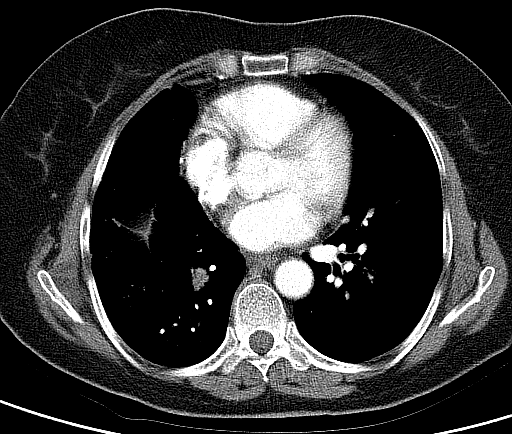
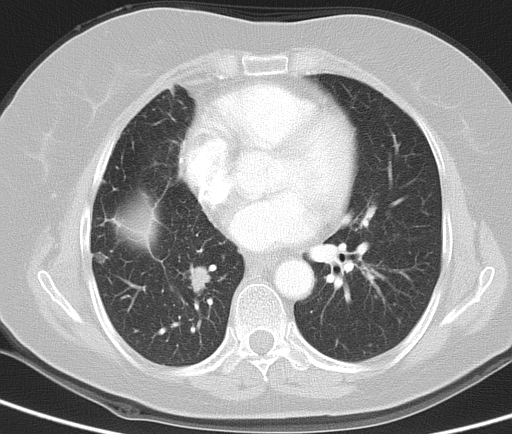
Chest CT, contrast-enhanced, axial slice, mediastinal window, then lung window.
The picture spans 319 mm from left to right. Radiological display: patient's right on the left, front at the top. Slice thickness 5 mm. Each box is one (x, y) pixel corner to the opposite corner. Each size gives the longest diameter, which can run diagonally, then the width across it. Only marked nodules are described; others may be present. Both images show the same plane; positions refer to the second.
{"findings": "Two nodules are seen on this slice. (1) 8 mm nodule in the right lower zone, within (95, 253) to (106, 263). (2) Solid nodule, 19 by 13 mm, in the basal zone of the right lung, away from the chest wall, within (192, 267) to (211, 294)."}